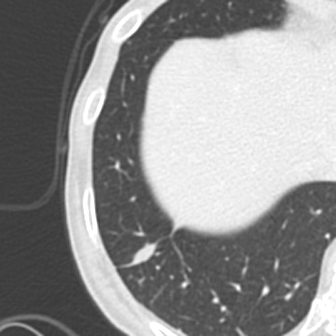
Chest CT, axial image, magnified, lung window.
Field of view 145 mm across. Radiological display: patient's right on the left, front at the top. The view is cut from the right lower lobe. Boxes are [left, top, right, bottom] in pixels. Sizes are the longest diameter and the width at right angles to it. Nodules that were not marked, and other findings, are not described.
This slice shows a solid lung nodule of about 12 x 4 mm in the right lower lobe. It lies within [133, 245, 154, 263].